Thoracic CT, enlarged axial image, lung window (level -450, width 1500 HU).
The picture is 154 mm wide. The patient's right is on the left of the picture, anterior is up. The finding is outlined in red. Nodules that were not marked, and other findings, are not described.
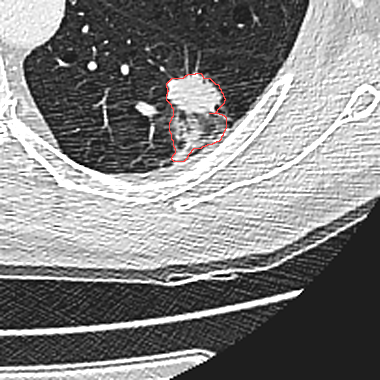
On this image: There is a mass in the lung, measuring about 36 x 27 mm.